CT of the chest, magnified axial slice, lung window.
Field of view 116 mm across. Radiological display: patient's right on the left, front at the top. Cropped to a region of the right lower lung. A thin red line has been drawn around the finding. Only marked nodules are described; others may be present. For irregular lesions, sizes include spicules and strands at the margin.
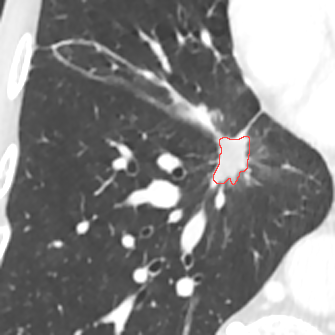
Findings: There is a solid nodule in the right lower zone, measuring about 1.8 x 1.2 cm.